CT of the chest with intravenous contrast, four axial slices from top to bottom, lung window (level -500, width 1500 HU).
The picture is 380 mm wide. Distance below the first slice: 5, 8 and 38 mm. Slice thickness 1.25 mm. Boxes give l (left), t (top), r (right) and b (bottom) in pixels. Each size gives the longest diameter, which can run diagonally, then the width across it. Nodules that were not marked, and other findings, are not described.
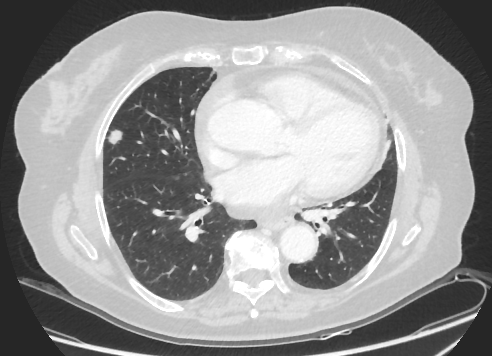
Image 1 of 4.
Solid nodule in the right lung, about 13 by 11 mm. Location on the image: l=108, t=130, r=122, b=144.
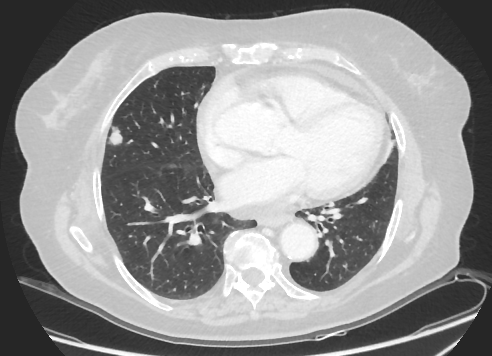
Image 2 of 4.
There is a solid nodule in the right lung, abutting the pleura, measuring about 15 by 13 mm. It is dense throughout, with no ground-glass part. It lies within l=109, t=126, r=123, b=144.
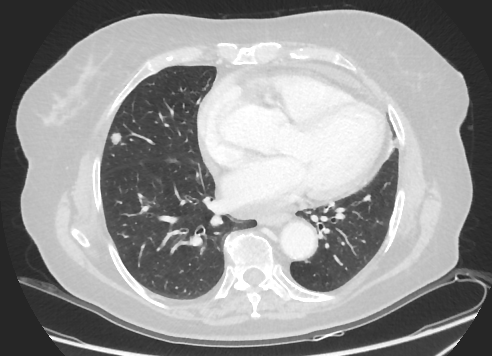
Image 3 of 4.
This slice shows a solid nodule of about 10 by 8 mm in the right lung. It is larger on the slices above. Its bounding box is l=112, t=133, r=121, b=145.
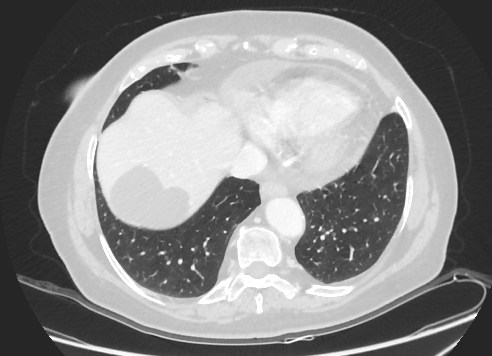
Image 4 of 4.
No marked nodule on this slice.
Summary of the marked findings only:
Solid nodule in the right lung, up to 15 mm on these images.